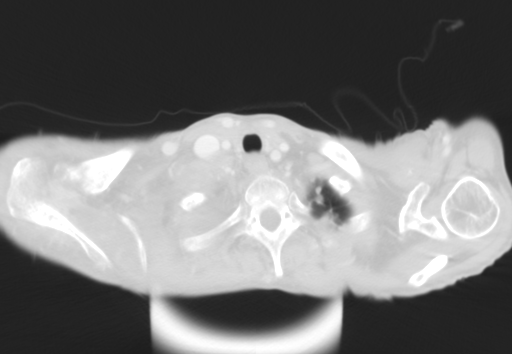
CT of the chest with intravenous contrast, six axial slices from top to bottom, lung window (level -450, width 1500 HU).
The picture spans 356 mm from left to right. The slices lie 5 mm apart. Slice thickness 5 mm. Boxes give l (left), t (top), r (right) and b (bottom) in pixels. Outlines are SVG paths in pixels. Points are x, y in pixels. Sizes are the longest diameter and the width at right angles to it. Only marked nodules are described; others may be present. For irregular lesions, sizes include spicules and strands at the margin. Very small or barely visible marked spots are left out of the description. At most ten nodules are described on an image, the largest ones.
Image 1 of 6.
This slice shows two pulmonary nodules. (1) Lung nodule, 13 x 7 mm, in the left apical zone, within l=315, t=187, r=324, b=205. (2) Lung nodule, 14 x 11 mm, in the apical zone of the left lung, abutting the mediastinal or hilar structures, within l=319, t=209, r=338, b=223.
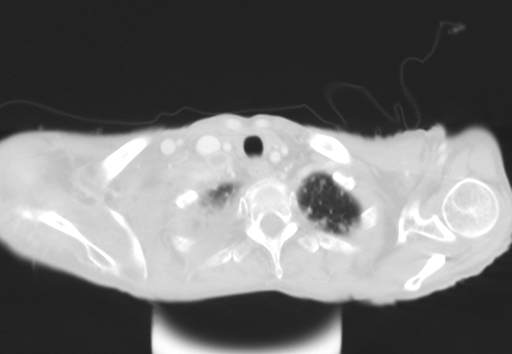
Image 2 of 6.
At least nine nodules are seen on this slice. (1) Lung nodule, 4 mm, in the right apical zone, at (226, 194). (2) Lung nodule, 3 mm, in the apical zone of the left lung, at (305, 191). (3) Lung nodule, 6 x 4 mm, in the apical zone of the left lung, abutting the mediastinal or hilar structures, at (309, 210). (4) Lung nodule, 3 mm, in the left apical lung, at (320, 203). (5) Lung nodule, 6 mm, in the apical zone of the left lung, within l=319, t=180, r=327, b=187. (6) 10 x 9 mm cluster of touching nodules or irregular nodule in the left apical lung, within l=314, t=217, r=327, b=229. (7) 6 x 4 mm lung nodule in the apical zone of the left lung, against the costal pleura, at (341, 190). (8) Lung nodule, 9 mm, in the left apical zone, against the costal pleura, within l=338, t=219, r=347, b=231. (9) Lung nodule, 10 x 4 mm, in the left apical zone, abutting the pleura, within l=349, t=218, r=357, b=229.
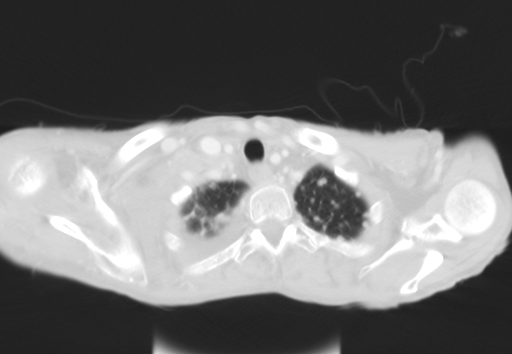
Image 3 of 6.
This slice shows many nodules. (1) Cluster of touching nodules or irregular nodule, 20 x 7 mm, in the right apical lung, abutting the pleura, outline M196 195L194 208L183 219L184 221L193 219L196 215L194 211L195 208L198 209V204L195 201L197 199Z. (2) Cluster of touching nodules or irregular nodule, 14 x 7 mm, in the right apical zone, in contact with the chest wall pleura, within l=199, t=182, r=219, b=193. (3) Irregular nodule or cluster of touching nodules, 29 x 16 mm, in the right apical zone, within l=199, t=203, r=233, b=235. (4) 4 mm lung nodule in the left apical lung, close to the pleura, at (303, 188). (5) Lung nodule, 5 x 3 mm, in the left apical lung, at (309, 209). (6) 4 mm lung nodule in the apical zone of the left lung, away from the chest wall, at (312, 199). (7) 13 x 6 mm cluster of touching nodules or irregular nodule in the left apical zone, against the mediastinum or hilum, outline M313 217V220L319 222L325 231L327 225L323 223L324 220L319 216Z. (8) Lung nodule, 7 mm, in the apical zone of the left lung, within l=317, t=177, r=327, b=186. (9) Lung nodule, 7 x 4 mm, in the left apical lung, against the mediastinum or hilum, within l=331, t=200, r=339, b=209. (10) 6 x 4 mm lung nodule in the left apical lung, within l=339, t=220, r=348, b=227.
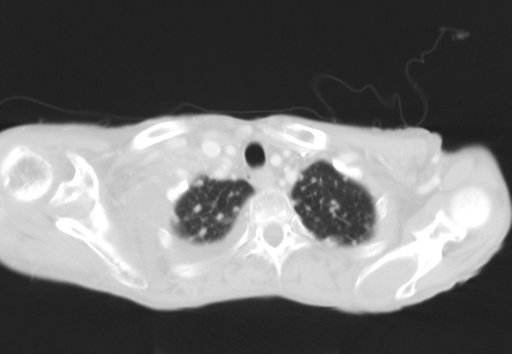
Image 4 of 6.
This slice shows many nodules. (1) Lung nodule, 7 x 5 mm, in the right apical zone, within l=193, t=204, r=201, b=212. (2) Lung nodule, 9 x 6 mm, in the right apical zone, within l=192, t=180, r=204, b=187. (3) 10 x 8 mm lesion in the apical zone of the right lung, within l=196, t=226, r=207, b=239. (4) 12 x 8 mm cluster of touching nodules or irregular nodule in the right apical lung, within l=216, t=212, r=233, b=223. (5) Cluster of touching nodules or irregular nodule, 9 x 5 mm, in the apical zone of the right lung, within l=229, t=191, r=240, b=198. (6) Lesion, 6 mm, in the apical zone of the right lung, within l=233, t=206, r=239, b=213. (7) 5 mm lung nodule in the left apical lung, within l=311, t=176, r=317, b=183. (8) Lung nodule, 15 x 7 mm, in the apical zone of the left lung, posterior, peripheral, within l=323, t=236, r=344, b=245. (9) 14 x 8 mm cluster of touching nodules or irregular nodule in the left apical zone, within l=329, t=199, r=340, b=218. (10) 12 x 5 mm cluster of touching nodules or irregular nodule in the left apical zone, within l=364, t=214, r=371, b=230.
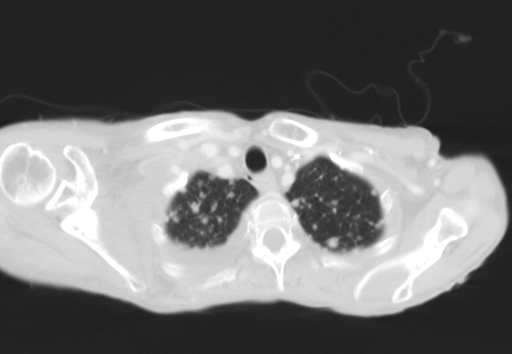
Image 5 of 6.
This slice shows many nodules. (1) Cluster of touching nodules or irregular nodule, 17 x 10 mm, in the right apical lung, within l=165, t=204, r=182, b=223. (2) Lung nodule, 10 x 8 mm, in the apical zone of the right lung, in contact with the chest wall pleura, within l=189, t=200, r=200, b=214. (3) Lung nodule, 6 x 4 mm, in the right apical lung, against the costal pleura, within l=199, t=192, r=206, b=200. (4) Irregular nodule or cluster of touching nodules, 16 x 8 mm, in the apical zone of the right lung, outline M202 213L198 216L202 223L208 228V232L210 234L213 230V224L207 227L206 225L208 223V217L206 214Z. (5) 9 x 7 mm cluster of touching nodules or irregular nodule in the right apical lung, within l=215, t=213, r=227, b=223. (6) 8 x 5 mm lung nodule in the apical zone of the right lung, anterior, against the mediastinum or hilum, within l=228, t=180, r=234, b=190. (7) 12 x 10 mm irregular nodule or cluster of touching nodules in the apical zone of the left lung, abutting the mediastinal or hilar structures, within l=291, t=196, r=307, b=209. (8) 10 x 9 mm lung nodule in the apical zone of the left lung, posteriorly, peripheral, within l=325, t=236, r=339, b=248. (9) 10 x 8 mm cluster of touching nodules or irregular nodule in the apical zone of the left lung, within l=326, t=200, r=337, b=213. (10) 9 x 7 mm irregular nodule or cluster of touching nodules in the apical zone of the left lung, within l=370, t=220, r=382, b=229.
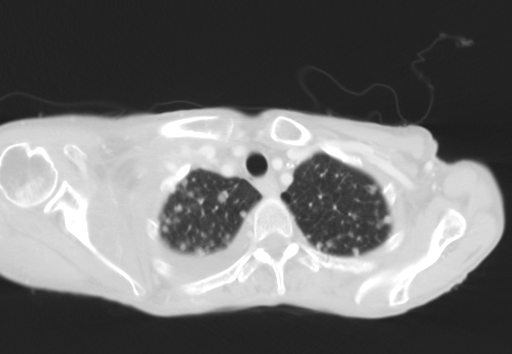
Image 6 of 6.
This slice shows many nodules. (1) 15 x 14 mm irregular nodule or cluster of touching nodules in the apical zone of the right lung, in contact with the chest wall pleura, within l=161, t=213, r=180, b=233. (2) Lung nodule, 8 mm, in the right apical zone, in contact with the chest wall pleura, within l=174, t=204, r=182, b=214. (3) 14 x 7 mm irregular nodule or cluster of touching nodules in the right apical zone, posterior, within l=179, t=236, r=195, b=250. (4) 7 x 5 mm lung nodule in the right apical zone, within l=195, t=197, r=204, b=206. (5) Cluster of touching nodules or irregular nodule, 15 x 8 mm, in the right apical zone, posteriorly, abutting the pleura, within l=194, t=241, r=214, b=253. (6) 10 x 8 mm lung nodule in the apical zone of the right lung, within l=217, t=191, r=228, b=203. (7) 13 x 10 mm irregular nodule or cluster of touching nodules in the right apical lung, within l=216, t=226, r=230, b=244. (8) Lung nodule, 9 mm, in the left apical zone, posterior, peripheral, within l=324, t=241, r=335, b=251. (9) Lung nodule, 8 x 6 mm, in the left apical zone, within l=369, t=186, r=377, b=196. (10) 14 x 13 mm irregular nodule or cluster of touching nodules in the left apical lung, in contact with the chest wall pleura, within l=375, t=211, r=391, b=229.
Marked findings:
These slices show multiple nodules in both lungs.